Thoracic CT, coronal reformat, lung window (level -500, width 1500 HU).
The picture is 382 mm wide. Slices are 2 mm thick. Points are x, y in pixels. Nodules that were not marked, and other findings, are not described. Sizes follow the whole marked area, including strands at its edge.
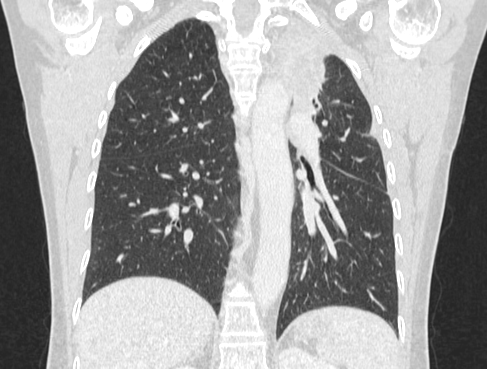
- Findings: There is an irregular solid lung mass in the left upper lobe, measuring about 6.4 x 5.2 cm.
- Appearance: It is of uniform soft-tissue density and hides the vessels within it.
- Position: (303, 71).
- Impression: Solid lung mass in the left upper lobe, 6.4 cm.